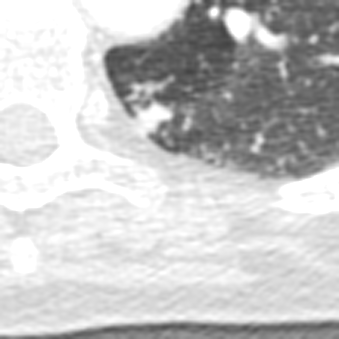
Thoracic CT, series of five magnified axial images, cranial to caudal, lung window (level -600, width 1500 HU).
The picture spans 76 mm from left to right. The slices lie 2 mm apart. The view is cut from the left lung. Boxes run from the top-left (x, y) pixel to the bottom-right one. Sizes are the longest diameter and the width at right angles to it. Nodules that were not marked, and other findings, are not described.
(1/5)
A solid nodule is seen in the left lung; it measures about 9 mm on this slice. Position: (136, 103) to (173, 138).
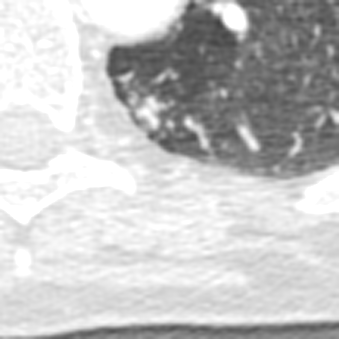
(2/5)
There is a solid nodule in the left lung, measuring about 8 mm. Its bounding box is (136, 97) to (167, 129).
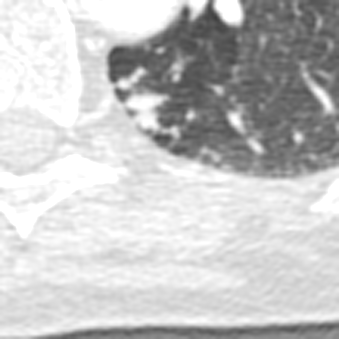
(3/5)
There is a cluster of touching nodules or irregular nodule in the left lung, measuring about 11 by 10 mm. Its bounding box is (127, 91) to (172, 134).
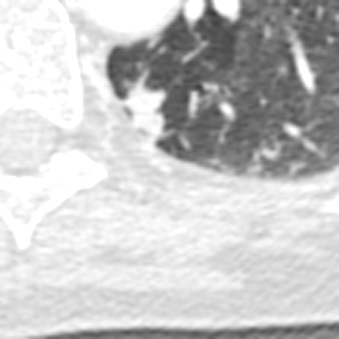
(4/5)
This slice shows a solid nodule of about 15 by 10 mm in the left lung. Location on the image: (127, 80) to (167, 140).
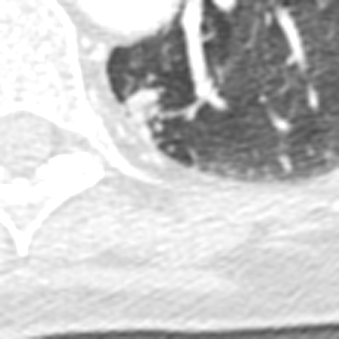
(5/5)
Solid nodule in the left lung, about 10 by 9 mm. It lies within (127, 88) to (161, 129).
Impression: Solid nodule in the left lung, up to 15 mm on these images.